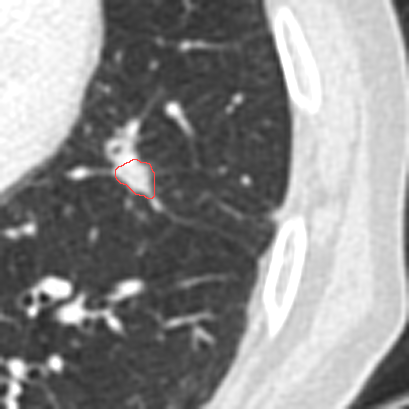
Thoracic CT, enlarged axial slice, lung window.
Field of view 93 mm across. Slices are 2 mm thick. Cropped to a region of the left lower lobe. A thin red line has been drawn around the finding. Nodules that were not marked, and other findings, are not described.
Findings: A solid nodule is seen in the left lower lobe, surrounded by aerated lung; it measures about 10 x 7 mm on this slice. It is of uniform soft-tissue density and hides the vessels within it.